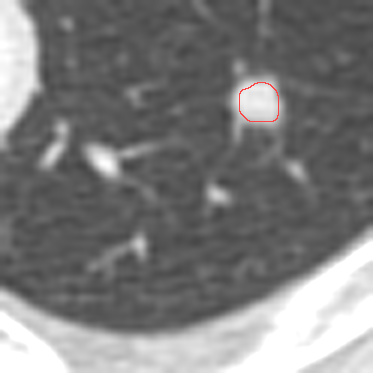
CT of the chest, magnified transverse slice, lung window.
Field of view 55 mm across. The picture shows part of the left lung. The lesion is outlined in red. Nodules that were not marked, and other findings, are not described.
Description: There is a solid nodule in the left lung, measuring about 6 mm.